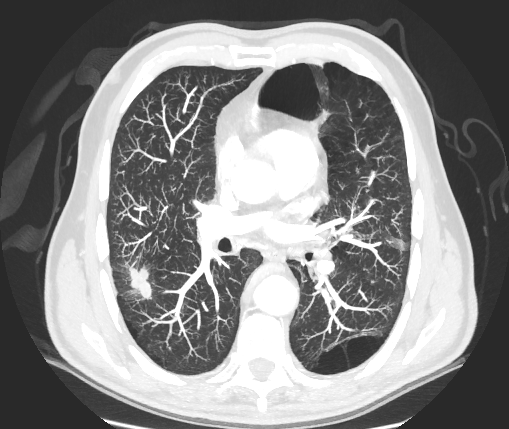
CT of the lungs, axial MIP over 10 mm, lung window (level -550, width 1400 HU).
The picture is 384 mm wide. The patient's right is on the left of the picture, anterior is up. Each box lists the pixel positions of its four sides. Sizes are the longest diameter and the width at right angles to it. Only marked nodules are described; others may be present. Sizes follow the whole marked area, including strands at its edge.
- Findings: This projection shows a cluster of touching nodules or irregular nodule of about 2.9 x 2.0 cm in the mid zone of the right lung.
- Position: left=129, top=265, right=151, bottom=300.